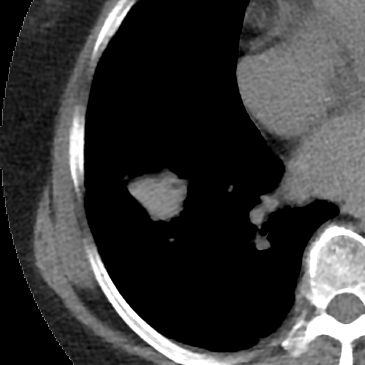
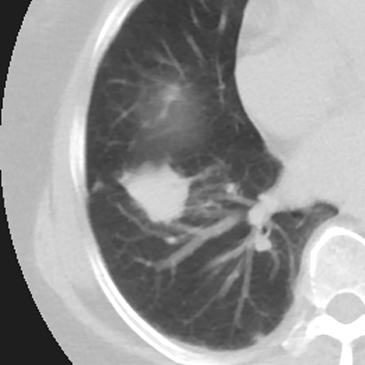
CT of the chest, targeted axial image, mediastinal window, then lung window.
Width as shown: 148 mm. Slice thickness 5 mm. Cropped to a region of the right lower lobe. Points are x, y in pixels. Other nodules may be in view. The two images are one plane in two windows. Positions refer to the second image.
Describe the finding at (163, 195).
Solid mass in the right lower lobe, about 30 x 24 mm. It is dense throughout, with no ground-glass part. On the soft-tissue window it remains visible, about 30 HU.